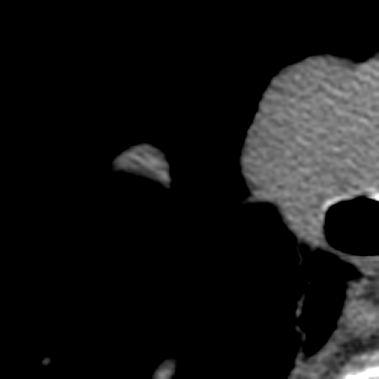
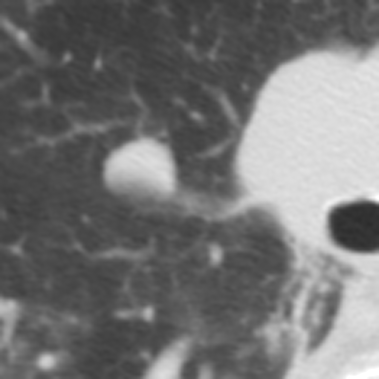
CT of the chest, enlarged transverse slice, shown in a soft-tissue window and a lung window.
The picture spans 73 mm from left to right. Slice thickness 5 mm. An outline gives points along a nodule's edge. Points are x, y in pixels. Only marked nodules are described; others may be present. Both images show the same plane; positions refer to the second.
FINDINGS: This slice shows a solid nodule of about 16 by 15 mm in the lung, surrounded by aerated lung. Its edge follows 108,156 101,173 107,195 123,202 154,204 178,195 178,154 164,134 142,129 135,141 122,142.
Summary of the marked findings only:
16 mm solid nodule in the lung.